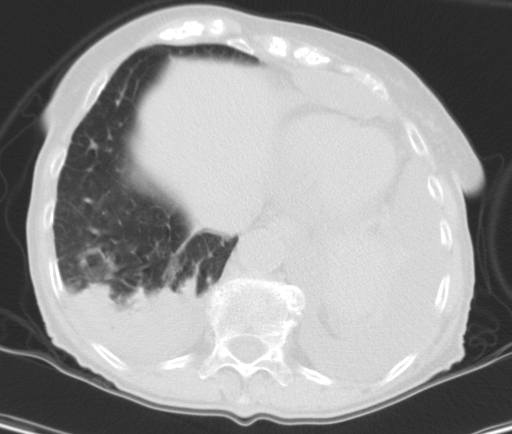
CT of the lungs without contrast, axial slice, lung window settings.
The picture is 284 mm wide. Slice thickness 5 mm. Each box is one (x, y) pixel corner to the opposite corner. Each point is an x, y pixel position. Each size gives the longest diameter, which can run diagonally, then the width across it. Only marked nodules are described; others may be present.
{"findings": "This slice shows three pulmonary lesions. (1) Lung nodule, 4 x 2 mm, in the right lung, at (89, 170). (2) 7 x 4 mm lung nodule in the right lung, subpleural, within (89, 138) to (96, 148). (3) 82 x 50 mm solid lesion in the right lung, posteriorly, within (67, 274) to (214, 361)."}